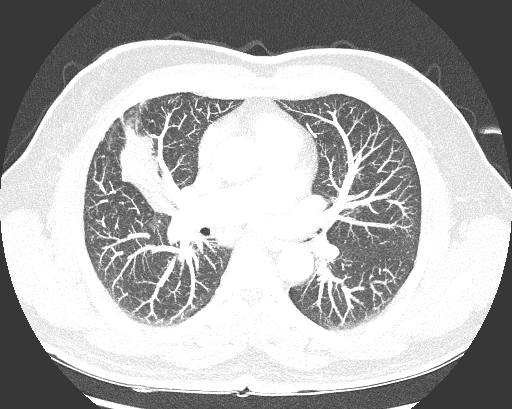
Thoracic CT, contrast-enhanced, axial MIP over 10 mm, lung window settings.
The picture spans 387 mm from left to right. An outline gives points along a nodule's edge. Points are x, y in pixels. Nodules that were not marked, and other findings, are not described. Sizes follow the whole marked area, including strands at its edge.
- Findings: Solid mass in the right mid zone, about 8.0 x 3.4 cm.
- Position: Its edge follows (126, 125) (122, 179) (136, 185) (155, 211) (177, 218) (156, 172) (158, 159) (150, 153) (151, 138) (136, 136).
- Impression: 8.0 cm solid mass in the right mid lung.